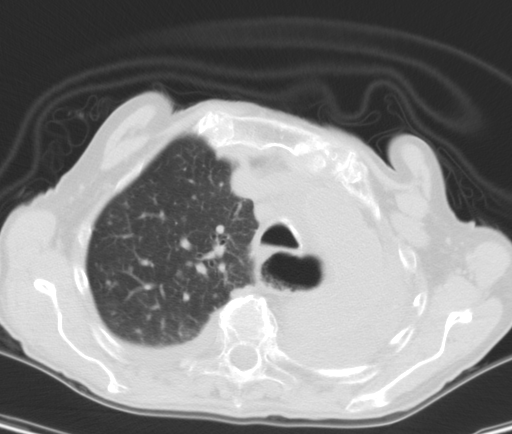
CT of the lungs, transverse slice, lung window settings.
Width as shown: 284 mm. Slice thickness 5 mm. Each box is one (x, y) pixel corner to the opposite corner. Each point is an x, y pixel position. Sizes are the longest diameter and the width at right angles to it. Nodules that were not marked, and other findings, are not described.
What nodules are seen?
This slice shows five pulmonary nodules. (1) Nodule, 0.4 x 0.4 cm, in the right lung, subpleural, within (105, 279) to (111, 286). (2) 0.4 x 0.3 cm nodule in the right lung, posterior, close to the pleura, at (138, 331). (3) 0.5 x 0.4 cm nodule, away from the chest wall, within (176, 271) to (182, 278). (4) Nodule, 0.4 x 0.4 cm, away from the chest wall, at (189, 262). (5) 0.3 x 0.3 cm nodule, posterior, at (215, 296).